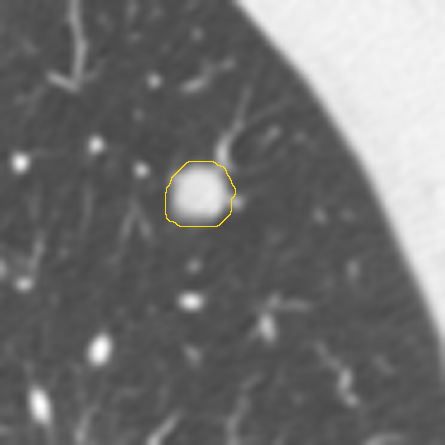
CT of the lungs, targeted axial image, lung window (level -600, width 1500 HU).
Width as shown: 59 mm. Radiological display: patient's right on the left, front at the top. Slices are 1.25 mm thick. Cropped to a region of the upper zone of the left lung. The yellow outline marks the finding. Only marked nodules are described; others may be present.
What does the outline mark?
Solid nodule in the upper zone of the left lung, about 1.0 x 0.9 cm.